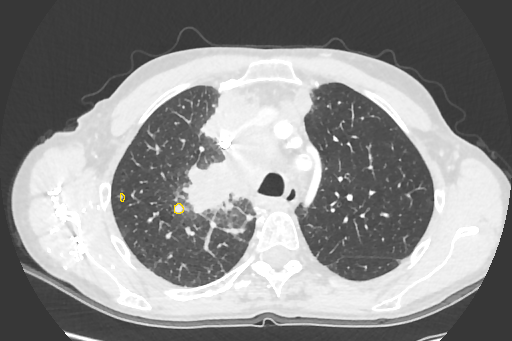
Thoracic CT, contrast-enhanced, axial slice, lung window settings.
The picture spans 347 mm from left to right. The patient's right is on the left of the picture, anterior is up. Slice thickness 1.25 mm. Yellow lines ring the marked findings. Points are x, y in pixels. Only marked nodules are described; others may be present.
Findings: This slice shows two pulmonary nodules. (1) Nodule, 0.4 x 0.2 cm, in the upper zone of the right lung, close to the pleura, at (122, 197). (2) 0.6 x 0.5 cm solid nodule in the upper zone of the right lung, at (178, 208).
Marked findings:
Multiple pulmonary nodules in the right lung, up to 0.6 cm here.